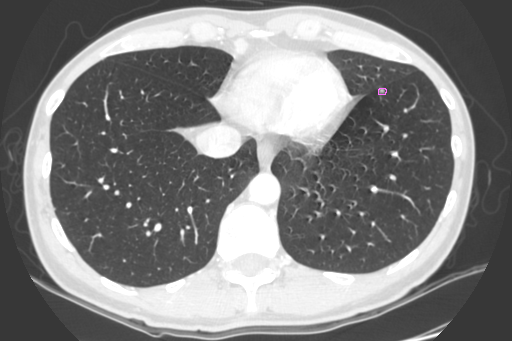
Chest CT, transverse slice, lung window.
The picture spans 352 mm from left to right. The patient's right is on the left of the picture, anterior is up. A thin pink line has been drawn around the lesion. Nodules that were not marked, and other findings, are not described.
{"findings": "There is a nodule in the left lower lung, anteriorly, measuring about 0.5 x 0.4 cm."}